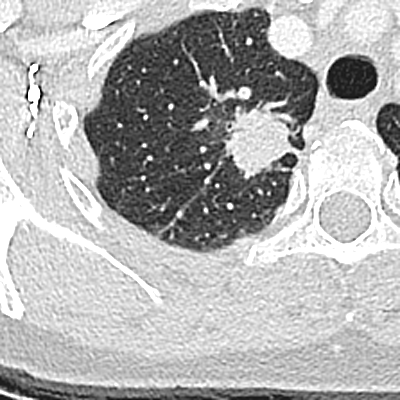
Thoracic CT, enlarged axial slice, lung window.
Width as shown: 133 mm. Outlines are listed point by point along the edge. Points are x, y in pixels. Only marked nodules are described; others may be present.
Description: There is a solid nodule in the lung, measuring about 24 x 22 mm. It is of uniform soft-tissue density and hides the vessels within it. Outline: (269, 111) (255, 109) (237, 115) (232, 129) (235, 133) (226, 141) (228, 153) (246, 172) (244, 178) (269, 171) (274, 161) (293, 151) (287, 142) (288, 126).
Summary: Solid nodule in the lung, 24 mm.